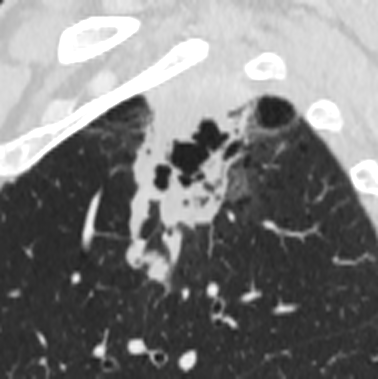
Chest CT, magnified sagittal reconstruction, lung window settings.
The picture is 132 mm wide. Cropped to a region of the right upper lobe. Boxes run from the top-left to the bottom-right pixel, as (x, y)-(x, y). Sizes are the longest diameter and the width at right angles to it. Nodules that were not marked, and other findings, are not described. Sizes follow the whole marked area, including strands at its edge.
Findings: This plane shows two pulmonary lesions. (1) Solid nodule, 0.9 x 0.7 cm, in the right lung, within (151, 257)-(169, 278). (2) 6.0 x 4.6 cm mass in the right upper lobe, within (132, 82)-(256, 221).
Impression: Two pulmonary lesions, the largest 6.0 cm on this plane.